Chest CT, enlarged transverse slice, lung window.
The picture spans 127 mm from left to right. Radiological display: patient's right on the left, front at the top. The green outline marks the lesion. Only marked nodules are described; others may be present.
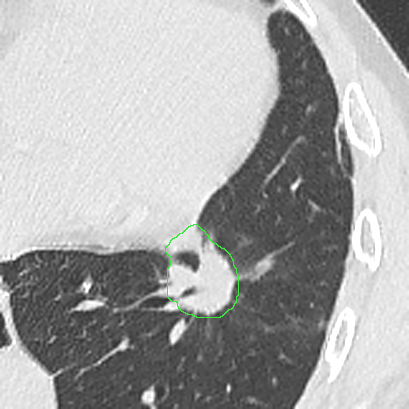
On this image: This slice shows a solid nodule of about 29 x 22 mm in the lung.
Impression: 29 mm solid nodule in the lung.